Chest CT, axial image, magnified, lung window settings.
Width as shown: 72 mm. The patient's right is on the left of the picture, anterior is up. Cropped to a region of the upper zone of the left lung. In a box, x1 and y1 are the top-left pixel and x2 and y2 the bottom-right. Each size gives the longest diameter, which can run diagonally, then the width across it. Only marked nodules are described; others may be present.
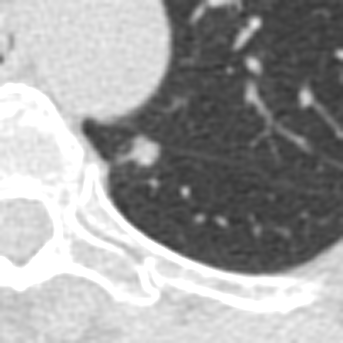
Description: There is a solid nodule in the left upper zone, measuring about 6 mm. Its bounding box is x1=136 y1=139 x2=159 y2=165.